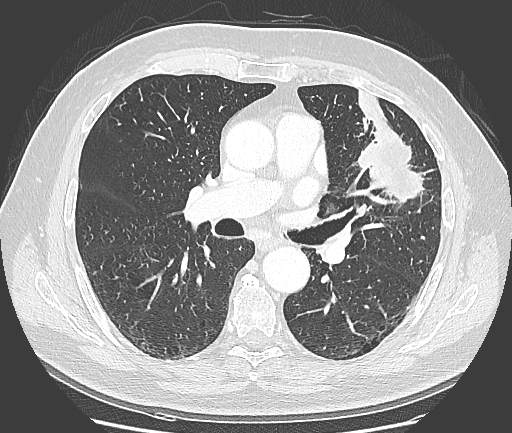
CT of the lungs, axial image at the level of the middle lung zones, lung window.
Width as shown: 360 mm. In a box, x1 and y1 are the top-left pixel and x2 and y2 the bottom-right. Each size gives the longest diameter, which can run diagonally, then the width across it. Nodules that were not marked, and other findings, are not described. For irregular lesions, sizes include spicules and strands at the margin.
Description: An irregular solid mass is seen in the left mid lung, anterior; it measures about 8.7 x 4.0 cm on this slice. It lies within x1=358 y1=89 x2=424 y2=203.